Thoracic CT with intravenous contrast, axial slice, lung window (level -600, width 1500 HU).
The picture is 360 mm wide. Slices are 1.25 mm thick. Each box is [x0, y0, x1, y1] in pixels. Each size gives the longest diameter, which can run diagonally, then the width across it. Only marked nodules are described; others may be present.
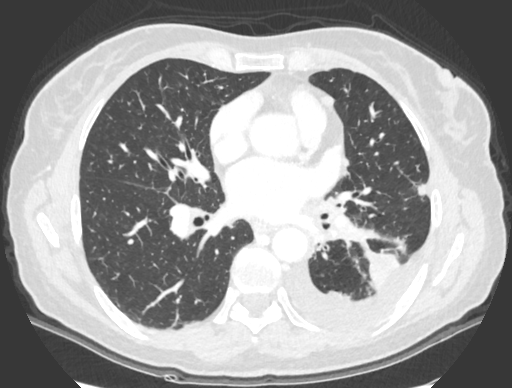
A solid nodule is seen in the left lung; it measures about 10 x 7 mm on this slice. Location on the image: [417, 184, 427, 196].